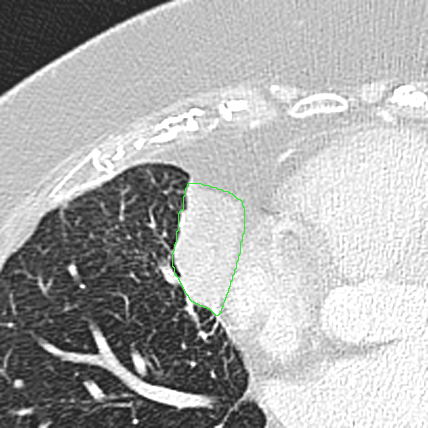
CT of the lungs, targeted axial image, lung window settings.
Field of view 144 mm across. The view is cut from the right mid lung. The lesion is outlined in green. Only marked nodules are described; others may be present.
On this image: A solid mass is seen in the mid zone of the right lung; it measures about 4.4 x 2.6 cm on this slice.